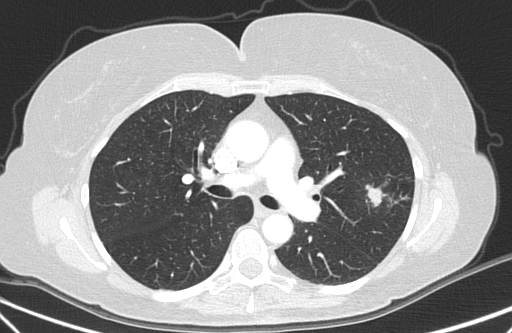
CT of the lungs with intravenous contrast, transverse slice through the mid lungs, lung window.
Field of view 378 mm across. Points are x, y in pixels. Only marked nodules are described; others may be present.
Description: A solid nodule is seen in the left mid zone, away from the chest wall; it measures about 17 by 12 mm on this slice. It is dense throughout, with no ground-glass part. Position: (375, 195).
Summary: 17 mm solid nodule in the mid zone of the left lung.